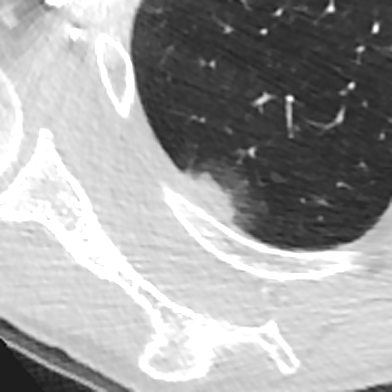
Thoracic CT, series of seven magnified axial images, cranial to caudal, lung window settings.
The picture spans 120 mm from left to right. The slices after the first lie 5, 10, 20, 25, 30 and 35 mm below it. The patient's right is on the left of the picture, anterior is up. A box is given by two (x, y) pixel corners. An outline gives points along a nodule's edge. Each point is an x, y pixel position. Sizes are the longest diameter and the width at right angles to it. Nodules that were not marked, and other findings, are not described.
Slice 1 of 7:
There is an elongated opacity in the lung, measuring about 21 by 7 mm. This slice passes near its upper edge. Its outline runs through (181, 170) (192, 186) (220, 212) (233, 216) (233, 199) (225, 187) (206, 172).
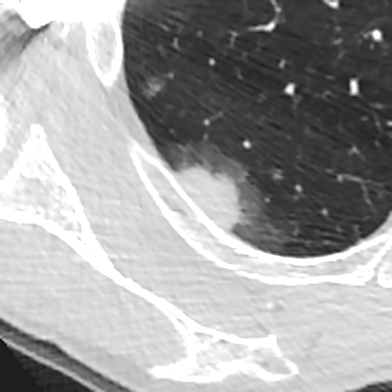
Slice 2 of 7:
There are two pulmonary nodules on this slice. (1) Nodule, 5 mm, within (147, 80)-(159, 96). (2) 24 by 12 mm part-solid nodule, within (179, 169)-(242, 228).
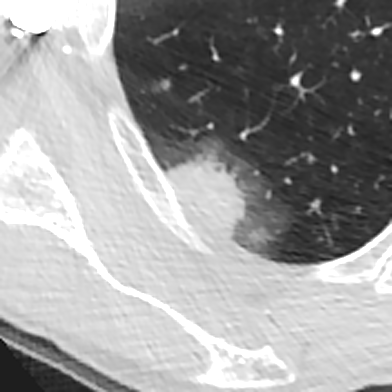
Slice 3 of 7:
There are two pulmonary lesions on this slice. (1) 6 by 4 mm nodule, within (154, 78)-(170, 92). (2) 32 by 19 mm part-solid mass, within (165, 154)-(244, 242).
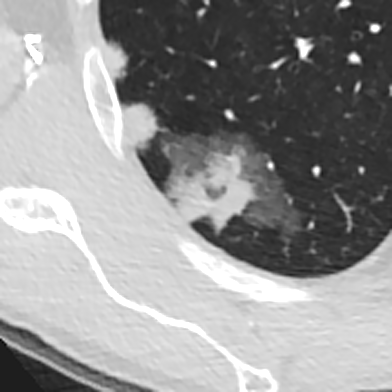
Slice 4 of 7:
This slice shows two pulmonary lesions. (1) Part-solid nodule, 17 by 11 mm, abutting the pleura, within (120, 102)-(159, 153). (2) 51 by 32 mm part-solid mass, abutting the pleura, within (158, 134)-(302, 240).
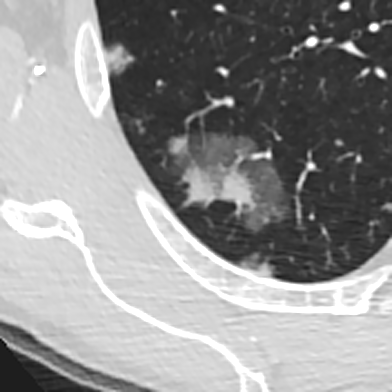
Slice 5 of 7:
This slice shows two pulmonary lesions. (1) Part-solid mass, 44 by 29 mm, within (165, 131)-(291, 233). (2) 11 by 7 mm nodule, within (238, 252)-(273, 275).
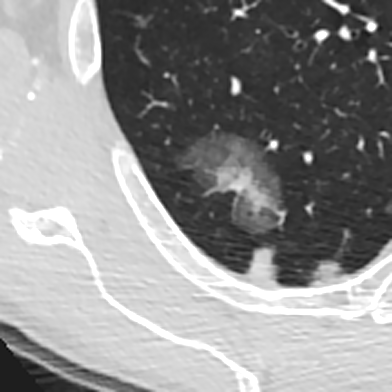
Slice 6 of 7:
There are three pulmonary lesions on this slice. (1) 38 by 25 mm part-solid mass, within (178, 129)-(286, 233). (2) 14 by 12 mm nodule, in contact with the chest wall pleura, within (246, 247)-(285, 286). (3) Nodule, 12 by 7 mm, within (308, 263)-(346, 284).
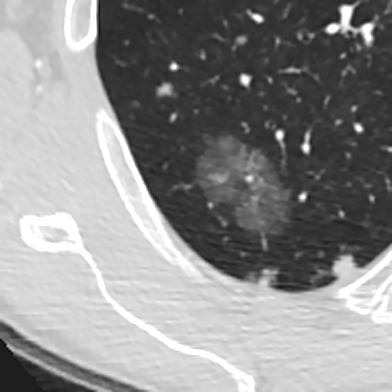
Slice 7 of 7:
This slice shows five pulmonary lesions. (1) 6 by 4 mm nodule, within (156, 82)-(173, 95). (2) Nodule, 4 mm, within (237, 38)-(248, 46). (3) 37 by 23 mm part-solid mass, within (196, 136)-(291, 237). (4) 6 mm nodule, within (259, 272)-(277, 286). (5) 7 mm nodule, within (334, 258)-(357, 277).
IMPRESSION: These slices show multiple lesions.